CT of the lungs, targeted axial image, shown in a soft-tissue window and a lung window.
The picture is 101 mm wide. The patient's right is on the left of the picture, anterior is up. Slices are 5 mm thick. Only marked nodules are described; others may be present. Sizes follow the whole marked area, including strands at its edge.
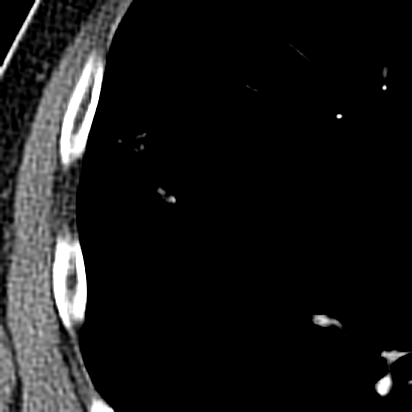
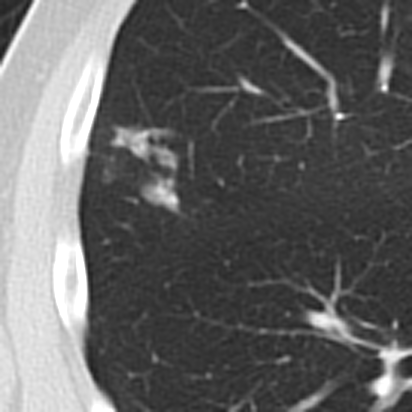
A nodule is seen in the lung, subpleural; it measures about 27 by 16 mm on this slice. It lies about 4 mm from the chest wall pleura.